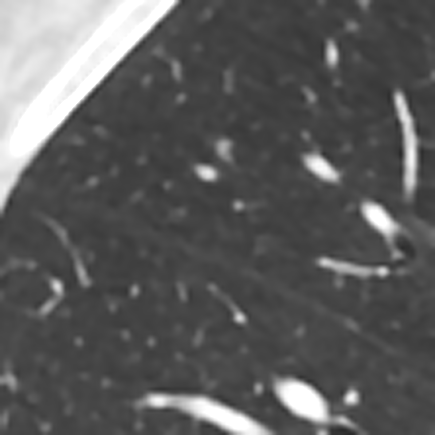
CT of the lungs, three magnified axial slices from top to bottom, lung window (level -550, width 1400 HU).
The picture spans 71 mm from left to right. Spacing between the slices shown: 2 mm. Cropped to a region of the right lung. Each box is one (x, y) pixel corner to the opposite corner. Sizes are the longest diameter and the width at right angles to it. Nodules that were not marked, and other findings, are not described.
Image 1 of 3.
This slice shows a solid nodule of about 0.4 x 0.3 cm in the right lung. This slice passes near its upper edge. Its bounding box is (219, 141) to (234, 162).
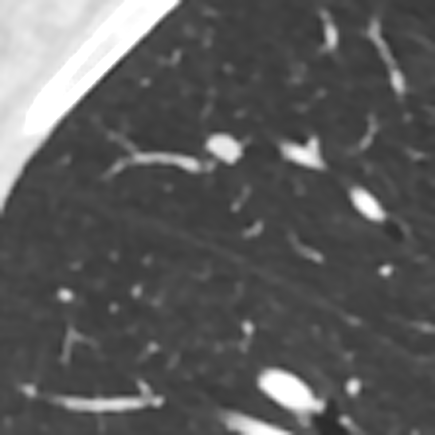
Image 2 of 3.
A solid nodule is seen in the right lung, surrounded by aerated lung; it measures about 0.7 x 0.4 cm on this slice. It lies within (208, 133) to (246, 164).
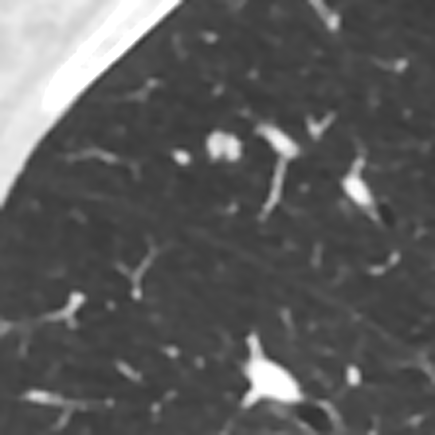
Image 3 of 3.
This slice shows a solid nodule of about 0.5 x 0.5 cm in the right lung. It lies within (212, 133) to (238, 160).
Impression: Solid nodule in the right lung. It is 0.7 x 0.4 cm at its widest and spans 6 mm craniocaudally.